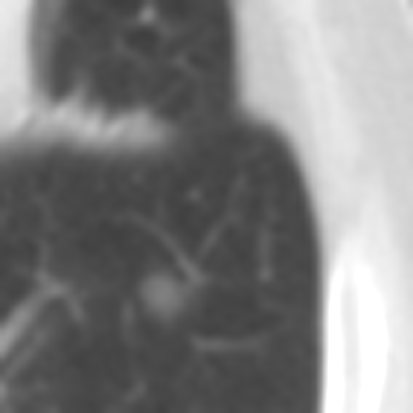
CT of the lungs, targeted axial slice, lung window (level -550, width 1400 HU).
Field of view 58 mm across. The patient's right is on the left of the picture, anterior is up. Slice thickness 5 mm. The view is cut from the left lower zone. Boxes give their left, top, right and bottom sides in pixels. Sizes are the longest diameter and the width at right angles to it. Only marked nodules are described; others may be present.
{"findings": "This slice shows a pulmonary nodule of about 0.7 x 0.6 cm in the left lower lung.", "position": "Its bounding box is left=142, top=273, right=185, bottom=324."}